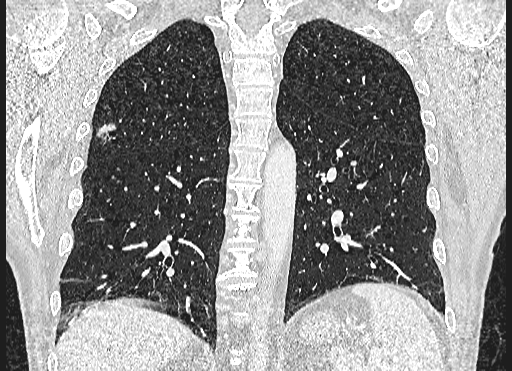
Thoracic CT with intravenous contrast, coronal reformat, lung window (level -450, width 1500 HU).
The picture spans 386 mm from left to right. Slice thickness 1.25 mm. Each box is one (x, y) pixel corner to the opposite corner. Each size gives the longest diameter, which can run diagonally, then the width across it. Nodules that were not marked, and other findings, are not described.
Findings: A lobulated or irregular nodule is seen in the right upper lung; it measures about 16 by 13 mm on this plane. Position: (97, 124) to (114, 140).
Summary: 16 mm nodule in the right upper zone.